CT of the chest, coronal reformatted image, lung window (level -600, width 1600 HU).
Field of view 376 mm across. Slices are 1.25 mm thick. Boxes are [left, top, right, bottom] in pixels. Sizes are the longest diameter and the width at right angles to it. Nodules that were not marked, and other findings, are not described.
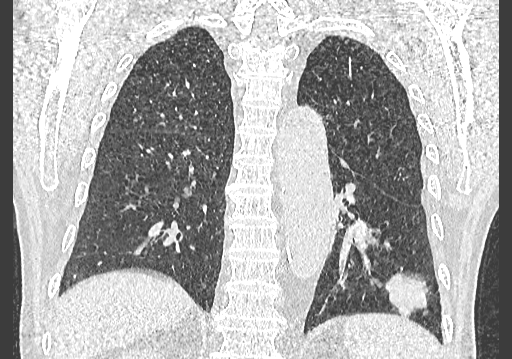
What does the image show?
Solid lung mass in the left basal zone, about 38 by 32 mm.
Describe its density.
It is dense throughout, with no ground-glass part.
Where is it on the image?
Location on the image: [384, 271, 428, 317].